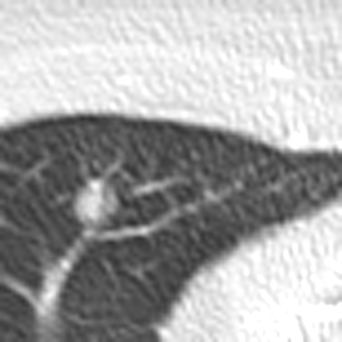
Thoracic CT, targeted transverse slice, lung window settings.
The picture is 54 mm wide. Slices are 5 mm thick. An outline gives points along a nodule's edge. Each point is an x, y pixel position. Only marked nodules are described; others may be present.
On this image: Solid nodule in the lung, about 0.8 x 0.7 cm. Its outline runs through 91,178 76,193 76,215 100,225 118,211 119,194 104,178.